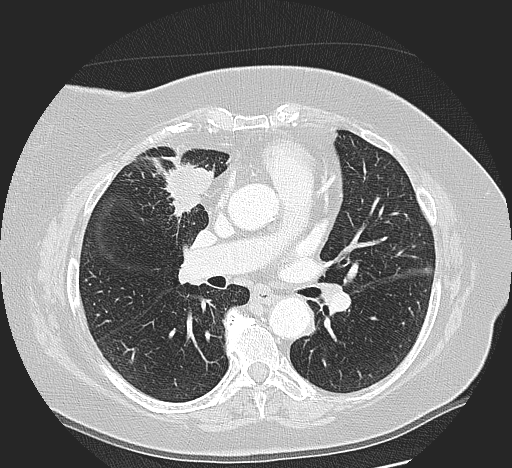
Thoracic CT with intravenous contrast, axial slice, lung window settings.
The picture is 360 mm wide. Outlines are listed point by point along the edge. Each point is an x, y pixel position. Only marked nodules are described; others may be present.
On this image: Solid mass in the mid zone of the right lung, anterior, abutting the mediastinal or hilar structures, about 43 by 30 mm. It is of uniform soft-tissue density and hides the vessels within it. Outline: (215, 169) (211, 171) (205, 168) (195, 168) (188, 164) (178, 166) (171, 171) (167, 177) (166, 189) (174, 200) (176, 207) (174, 214) (177, 217) (190, 212) (202, 200) (215, 177).